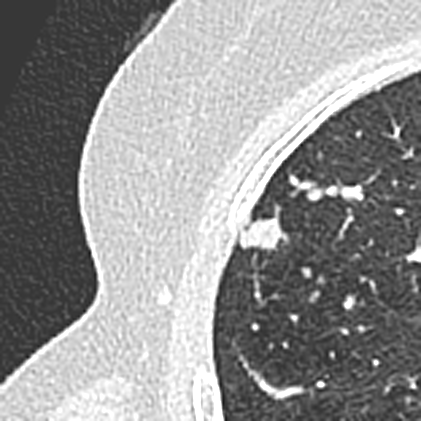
CT of the lungs, magnified transverse slice, lung window settings.
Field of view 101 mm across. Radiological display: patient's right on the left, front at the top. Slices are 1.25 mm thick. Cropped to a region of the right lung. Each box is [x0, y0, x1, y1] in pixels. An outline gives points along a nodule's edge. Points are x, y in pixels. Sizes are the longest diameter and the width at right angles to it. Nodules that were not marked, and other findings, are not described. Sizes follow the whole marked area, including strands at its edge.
This slice shows at least three nodules. (1) 11 by 9 mm solid nodule in the right lung, outline 257,219 243,233 240,243 272,253 285,235 280,221. (2) 18 by 6 mm cluster of touching nodules or irregular nodule in the right lung, peripheral, outline 291,181 306,191 311,201 320,201 327,194 334,199 341,196 346,201 363,198 359,186 326,192 317,184 303,184 295,178. (3) Nodule, 4 mm, in the right lung, within [345, 297, 358, 312].